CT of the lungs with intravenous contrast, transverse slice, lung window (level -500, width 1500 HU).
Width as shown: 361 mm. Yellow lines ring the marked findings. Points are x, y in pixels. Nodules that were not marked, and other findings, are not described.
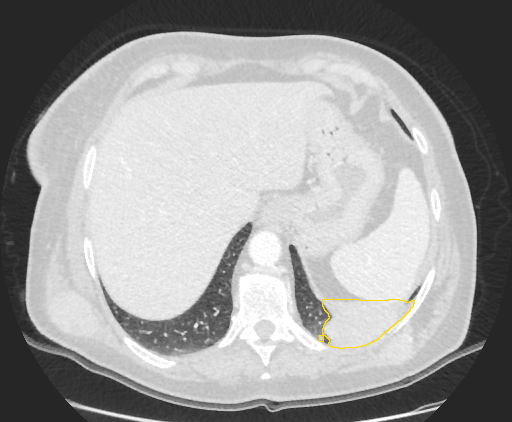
FINDINGS: There are two pulmonary lesions on this slice. (1) 3 mm nodule in the lower zone of the left lung, posteriorly, at (321, 337). (2) Solid mass, 67 by 39 mm, in the left lower lobe, posterior, at (352, 323).
Summary: Multiple pulmonary lesions in the left lung, up to 67 mm here.